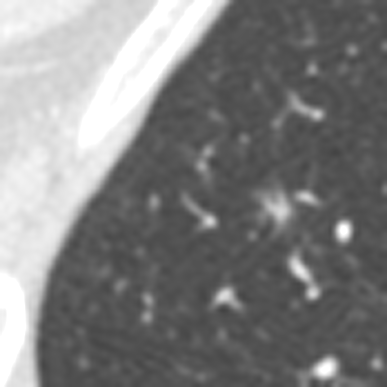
CT of the lungs, targeted axial image, lung window.
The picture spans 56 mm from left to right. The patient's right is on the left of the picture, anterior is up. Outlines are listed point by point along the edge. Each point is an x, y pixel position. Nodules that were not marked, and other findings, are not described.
- Findings: There is a nodule in the lung, measuring about 3 mm.
- Position: Its outline runs through 280,202 271,208 282,224 291,210.